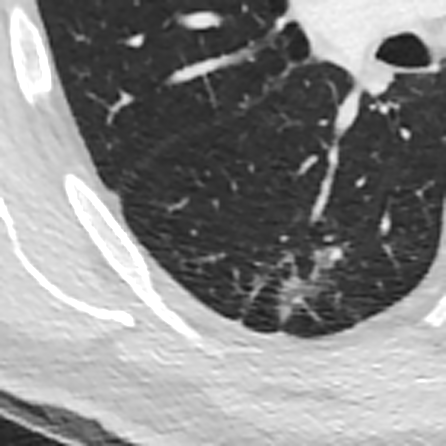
CT of the lungs, series of eight enlarged axial images, cranial to caudal, lung window settings.
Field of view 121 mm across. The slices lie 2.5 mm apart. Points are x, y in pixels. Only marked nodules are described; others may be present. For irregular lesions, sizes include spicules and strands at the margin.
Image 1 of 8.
Solid nodule in the lung, about 12 by 8 mm. It is larger on the slices below.
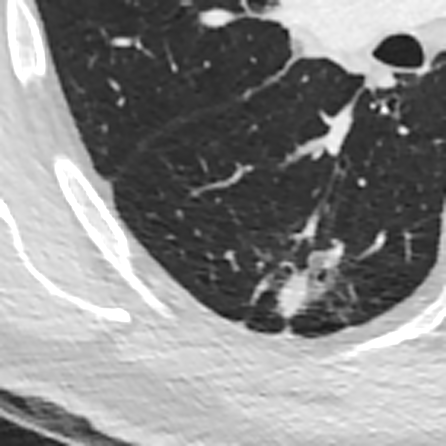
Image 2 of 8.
Solid nodule in the lung, about 15 by 10 mm. This slice passes near its upper edge.
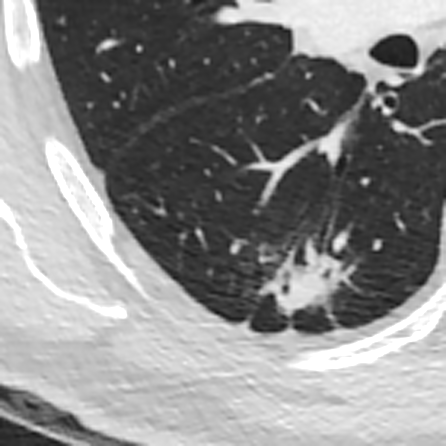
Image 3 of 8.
Solid nodule in the lung, about 23 by 16 mm. It is of uniform soft-tissue density and hides the vessels within it.
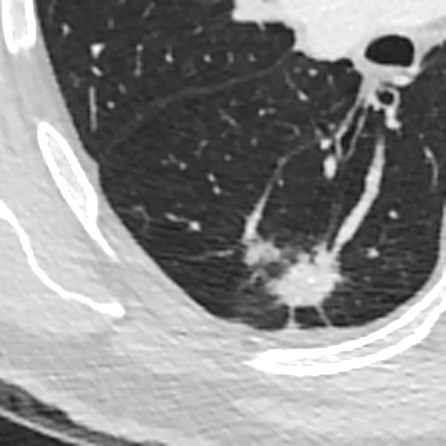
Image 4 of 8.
This slice shows two pulmonary nodules. (1) 10 by 7 mm solid nodule, at (260, 254). (2) 22 by 16 mm solid nodule, at (308, 283).
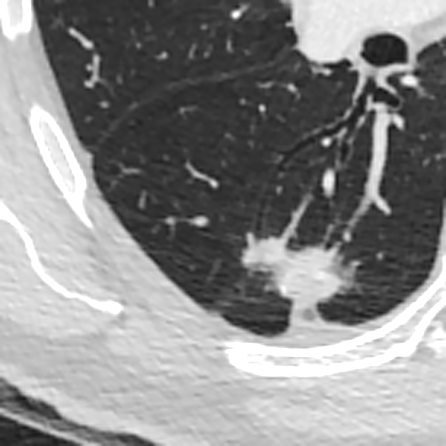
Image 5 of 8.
An irregular nodule or cluster of touching nodules is seen in the lung; it measures about 28 by 19 mm on this slice.
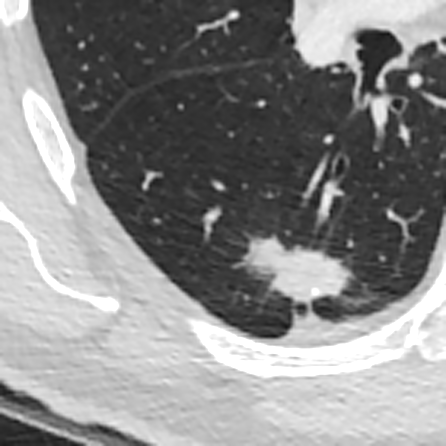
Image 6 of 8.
There is a solid nodule in the lung, measuring about 28 by 15 mm.
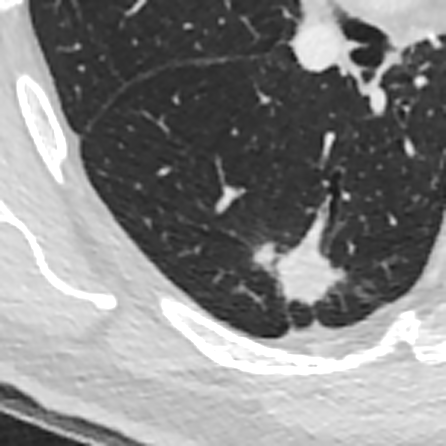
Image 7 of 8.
There is a solid nodule in the lung, measuring about 17 by 15 mm.
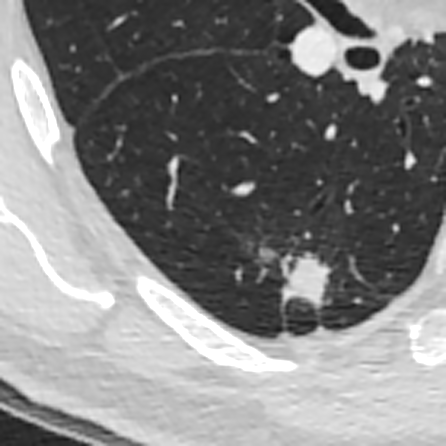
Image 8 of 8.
Solid nodule in the lung, about 13 by 11 mm. This slice passes near its lower edge.
Conclusion: Solid nodule in the lung. It measures 28 by 19 mm on its widest slice and 20 mm from top to bottom, volume about 3.7 mL.